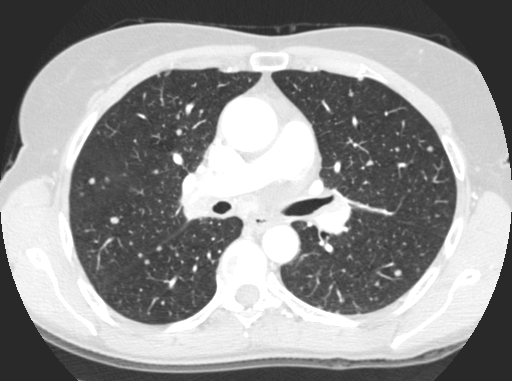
CT of the lungs, transverse slice, lung window settings.
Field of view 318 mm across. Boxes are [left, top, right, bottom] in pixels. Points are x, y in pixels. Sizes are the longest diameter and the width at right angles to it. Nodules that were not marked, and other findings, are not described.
- Findings: There are four pulmonary nodules on this slice. (1) Nodule, 4 mm, in the mid zone of the right lung, at (91, 182). (2) 5 mm nodule in the right mid zone, surrounded by aerated lung, within [112, 217, 118, 222]. (3) 5 mm nodule in the left mid lung, posteriorly, close to the pleura, within [395, 270, 402, 276]. (4) 4 mm nodule in the left mid lung, subpleural, at (430, 149).
- Impression: Multiple pulmonary nodules in both lungs, up to 5 mm here.